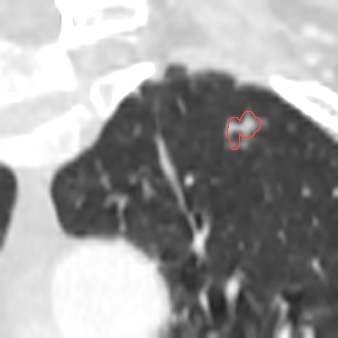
Chest CT, magnified coronal reformat, lung window.
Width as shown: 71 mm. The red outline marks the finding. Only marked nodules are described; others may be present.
FINDINGS: A cluster of touching nodules or irregular nodule is seen in the lung; it measures about 0.8 x 0.6 cm on this plane.